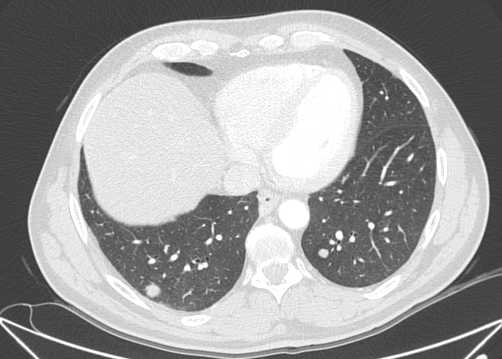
CT of the lungs with intravenous contrast, transverse slice, lung window settings.
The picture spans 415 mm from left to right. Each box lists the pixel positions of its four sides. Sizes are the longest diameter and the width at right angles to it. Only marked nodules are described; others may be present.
Findings: This slice shows two pulmonary nodules. (1) 1.4 x 1.3 cm solid nodule in the right lower lung, posteriorly, within left=146, top=282, right=160, bottom=298. (2) Nodule, 0.9 x 0.8 cm, in the left lower zone, posterior, away from the chest wall, within left=318, top=249, right=328, bottom=258.
Impression: Multiple pulmonary nodules in both lungs, up to 1.4 cm here.